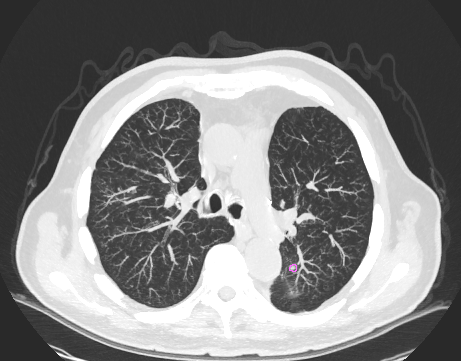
CT of the lungs without contrast, axial MIP over 10 mm, lung window (level -550, width 1400 HU).
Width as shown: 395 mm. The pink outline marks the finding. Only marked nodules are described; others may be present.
Findings: A nodule is seen in the left lung, posteriorly; it measures about 5 mm on this projection.
Summary: Nodule in the left lung, mean diameter 5 mm.